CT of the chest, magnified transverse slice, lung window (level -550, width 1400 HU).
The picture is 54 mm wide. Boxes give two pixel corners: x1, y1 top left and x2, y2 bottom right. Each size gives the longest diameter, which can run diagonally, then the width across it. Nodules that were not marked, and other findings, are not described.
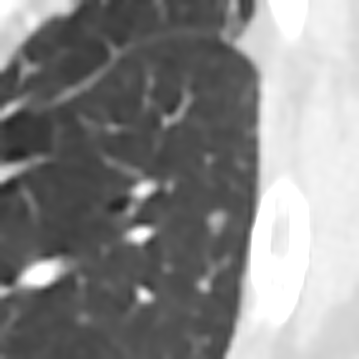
This slice shows a nodule of about 4 mm in the lung. Its bounding box is x1=211 y1=211 x2=229 y2=234.